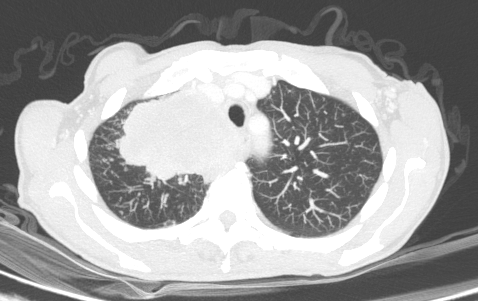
Thoracic CT, 9 mm axial MIP, lung window.
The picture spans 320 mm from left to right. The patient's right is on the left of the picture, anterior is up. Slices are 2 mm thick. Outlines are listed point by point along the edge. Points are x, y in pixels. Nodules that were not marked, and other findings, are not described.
Solid mass in the right upper lobe, about 8.6 x 6.4 cm. Its edge follows (138, 104) (125, 121) (119, 146) (126, 162) (146, 166) (152, 179) (201, 173) (205, 183) (213, 184) (245, 156) (245, 138) (224, 107) (202, 89) (189, 87).